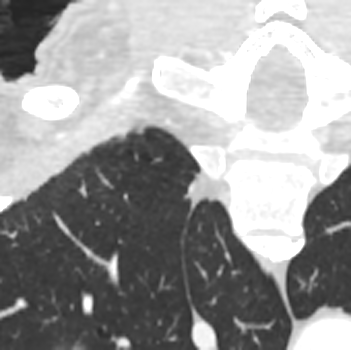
CT of the lungs, targeted coronal reformatted image, lung window.
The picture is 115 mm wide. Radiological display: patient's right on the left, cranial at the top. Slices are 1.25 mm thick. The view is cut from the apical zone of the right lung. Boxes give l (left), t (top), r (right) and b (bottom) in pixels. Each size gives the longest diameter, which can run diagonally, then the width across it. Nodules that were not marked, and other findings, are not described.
{"findings": "This plane shows a lesion of about 12 x 9 mm in the right apical lung.", "position": "Its bounding box is l=190, t=180, r=224, b=205."}